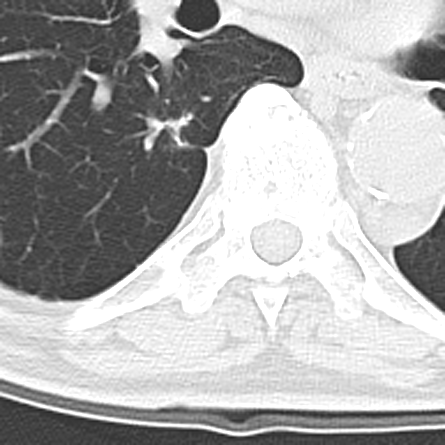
Thoracic CT, magnified axial slice, lung window.
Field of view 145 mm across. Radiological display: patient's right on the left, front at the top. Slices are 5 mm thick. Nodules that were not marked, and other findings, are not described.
There is a nodule in the lung, measuring about 15 by 12 mm.